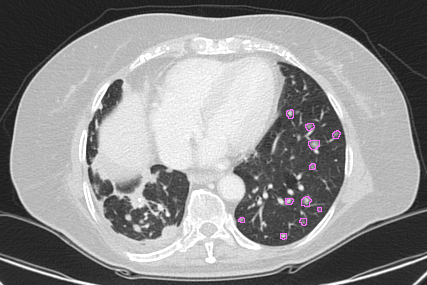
Thoracic CT, transverse slice at the level of the lower lung zones, lung window settings.
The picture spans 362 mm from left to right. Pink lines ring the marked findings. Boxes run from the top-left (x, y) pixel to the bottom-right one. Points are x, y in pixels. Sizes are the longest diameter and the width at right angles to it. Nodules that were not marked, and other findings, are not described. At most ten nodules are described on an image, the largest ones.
- Findings: This slice shows 11 pulmonary nodules. (1) 0.4 x 0.3 cm nodule in the left lower lung, posteriorly, at (242, 220). (2) Nodule, 0.4 x 0.4 cm, in the left lower zone, posteriorly, subpleural, at (283, 236). (3) Nodule, 0.6 x 0.4 cm, in the left lower zone, posteriorly, surrounded by aerated lung, within (286, 199) to (292, 203). (4) 0.6 x 0.5 cm nodule in the left lower zone, anteriorly, at (290, 113). (5) Nodule, 0.5 x 0.5 cm, in the left lower lung, posterior, close to the pleura, at (303, 221). (6) 0.8 x 0.7 cm nodule in the lower zone of the left lung, posterior, within (302, 197) to (310, 205). (7) Nodule, 0.6 x 0.5 cm, in the lower zone of the left lung, within (306, 124) to (313, 129). (8) 0.5 x 0.4 cm nodule in the left lower zone, at (312, 166). (9) Nodule, 0.8 x 0.7 cm, in the left lower lung, surrounded by aerated lung, within (309, 141) to (318, 148). (10) Nodule, 0.6 x 0.5 cm, in the left lower zone, peripheral, within (333, 131) to (339, 137).